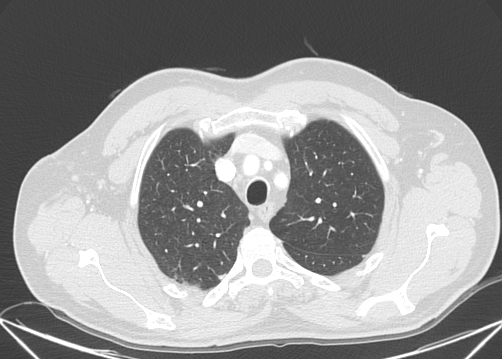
Chest CT, contrast-enhanced, six axial slices from top to bottom, lung window (level -600, width 1600 HU).
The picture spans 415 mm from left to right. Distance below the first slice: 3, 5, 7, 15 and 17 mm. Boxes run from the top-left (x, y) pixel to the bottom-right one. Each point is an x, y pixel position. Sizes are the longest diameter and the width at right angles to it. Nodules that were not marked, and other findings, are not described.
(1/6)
A nodule is seen in the right upper zone, posteriorly, against the mediastinum or hilum; it measures about 6 x 4 mm on this slice. Position: (218, 274) to (225, 280).
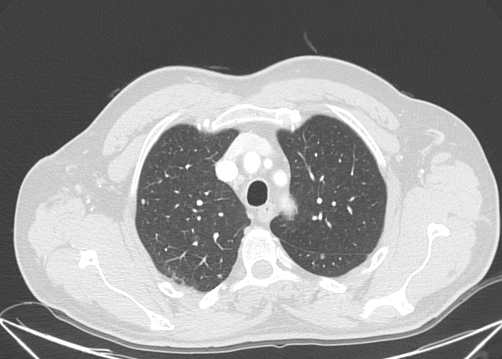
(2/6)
This slice shows two pulmonary nodules. (1) Nodule, 6 x 4 mm, in the right upper lung, peripheral, at (143, 201). (2) Nodule, 6 mm, in the upper zone of the left lung, posteriorly, within (320, 253) to (326, 259).
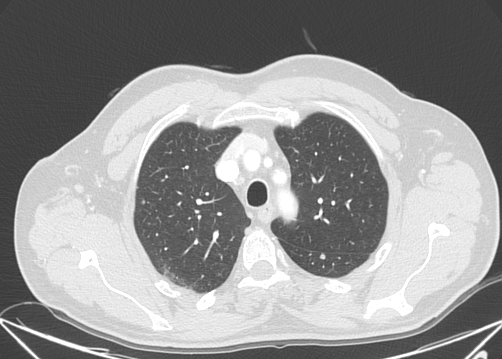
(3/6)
There are two pulmonary nodules on this slice. (1) 6 x 4 mm nodule in the right upper lung, peripheral, at (143, 202). (2) Nodule, 6 mm, in the left upper zone, posterior, at (323, 256).
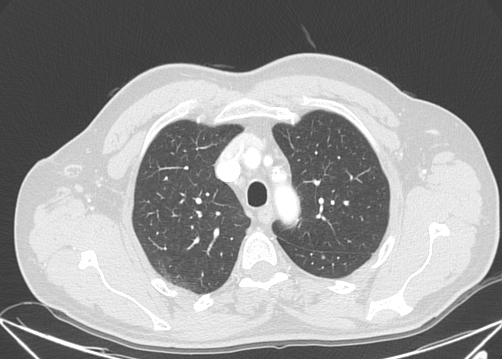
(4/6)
A nodule is seen in the upper zone of the left lung, posteriorly; it measures about 4 mm on this slice. It is larger on the slices above. Location on the image: (323, 257).
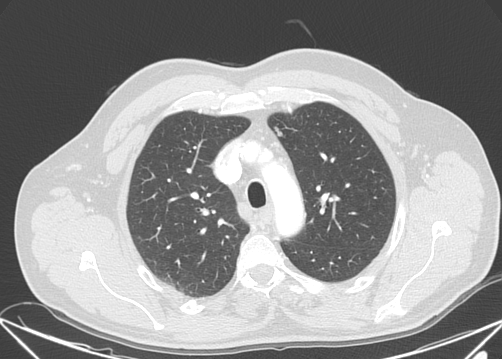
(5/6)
There is a nodule in the left upper zone, anteriorly, measuring about 9 x 5 mm. Position: (275, 127) to (282, 136).
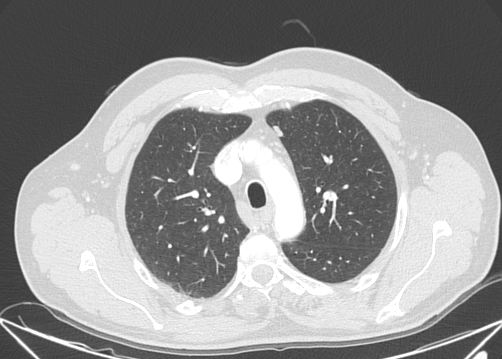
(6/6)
This slice shows a nodule of about 10 x 6 mm in the left upper lung, anteriorly, against the mediastinum or hilum. It lies within (274, 126) to (283, 136).
Impression: These slices show multiple nodules in both lungs.